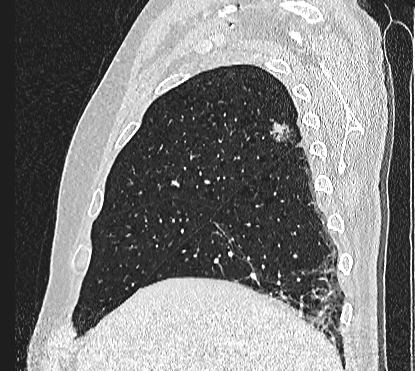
Chest CT with intravenous contrast, sagittal reformat, lung window settings.
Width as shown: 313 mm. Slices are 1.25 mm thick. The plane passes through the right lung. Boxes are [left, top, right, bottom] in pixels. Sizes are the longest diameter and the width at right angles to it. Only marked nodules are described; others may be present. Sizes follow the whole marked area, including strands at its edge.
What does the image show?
Nodule in the right upper zone, posterior, about 1.6 x 1.4 cm.
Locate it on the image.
Position: [269, 124, 289, 140].